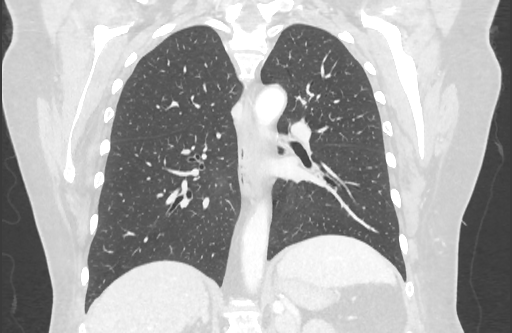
Chest CT with intravenous contrast, coronal reformat, lung window (level -600, width 1600 HU).
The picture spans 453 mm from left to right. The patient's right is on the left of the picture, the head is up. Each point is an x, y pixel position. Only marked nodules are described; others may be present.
Findings: A solid lesion is seen in the left upper lobe; it measures about 8 x 5 mm on this plane. It is of uniform soft-tissue density and hides the vessels within it. It lies at (303, 101).
Summary: 8 mm solid lesion in the left upper lobe.